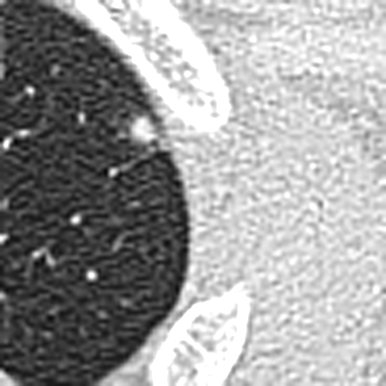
Chest CT, magnified axial slice, lung window settings.
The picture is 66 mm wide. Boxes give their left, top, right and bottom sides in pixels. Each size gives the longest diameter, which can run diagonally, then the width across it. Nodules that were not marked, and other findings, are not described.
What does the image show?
Solid nodule in the lung, about 5 mm.
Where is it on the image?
Position: left=130, top=118, right=158, bottom=142.